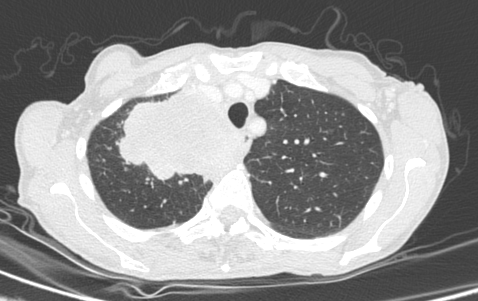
CT of the lungs, contrast-enhanced, an overview slice, then enlarged views.
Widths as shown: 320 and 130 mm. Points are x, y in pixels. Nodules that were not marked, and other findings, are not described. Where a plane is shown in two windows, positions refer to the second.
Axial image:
A solid mass is seen in the right upper lobe; it measures about 85 by 59 mm on this slice. Position: (189, 135).
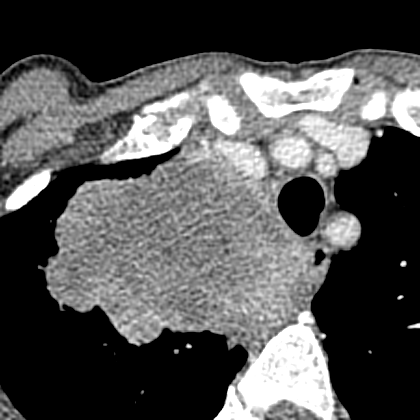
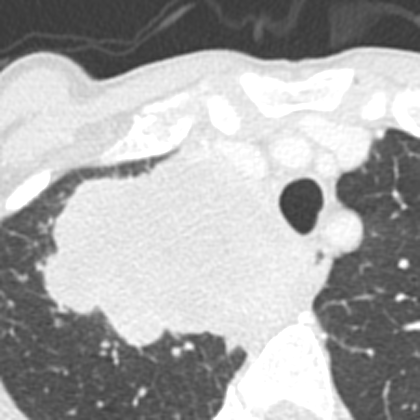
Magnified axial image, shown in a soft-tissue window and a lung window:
The mass measures about 85 by 59 mm here. On the soft-tissue window it remains visible, about 60 HU.
Impression: Solid mass in the right upper lobe, up to 85 mm on these images.